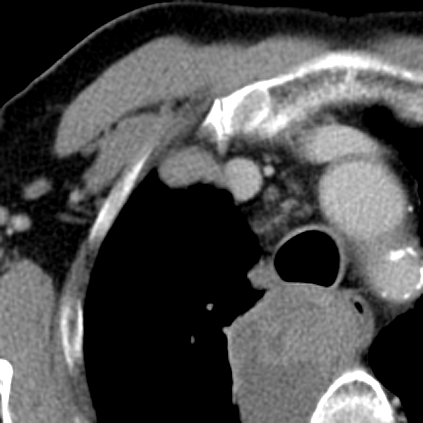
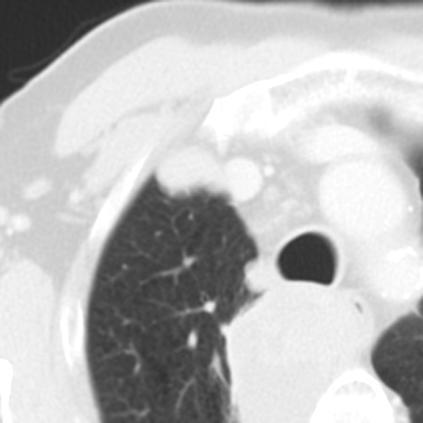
CT of the chest, transverse slice, magnified, shown in a soft-tissue window and a lung window.
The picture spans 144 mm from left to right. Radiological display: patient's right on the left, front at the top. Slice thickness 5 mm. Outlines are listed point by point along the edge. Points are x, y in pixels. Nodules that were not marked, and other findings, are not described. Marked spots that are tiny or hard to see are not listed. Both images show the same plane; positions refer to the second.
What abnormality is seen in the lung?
A solid lesion is seen in the lung; it measures about 35 by 17 mm on this slice.
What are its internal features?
It is of soft-tissue attenuation, about 50 HU.
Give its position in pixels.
Outline: (159, 172) (159, 186) (172, 195) (215, 193) (232, 201) (248, 201) (259, 192) (261, 186) (259, 172) (248, 159) (234, 157) (219, 163) (205, 149) (184, 149) (168, 159).